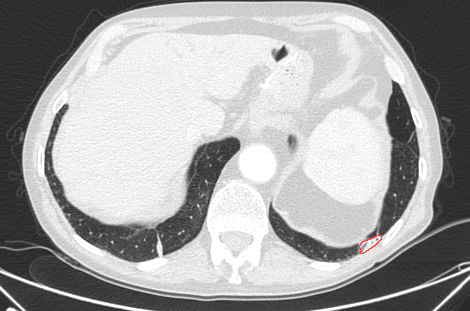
Thoracic CT, axial image, lung window (level -550, width 1400 HU).
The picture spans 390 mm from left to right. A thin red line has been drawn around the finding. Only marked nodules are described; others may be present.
On this image: Elongated solid nodule in the left lower lobe, posteriorly, in contact with the chest wall pleura, about 21 by 8 mm.
IMPRESSION: Left lower lobe: solid nodule, 21 mm.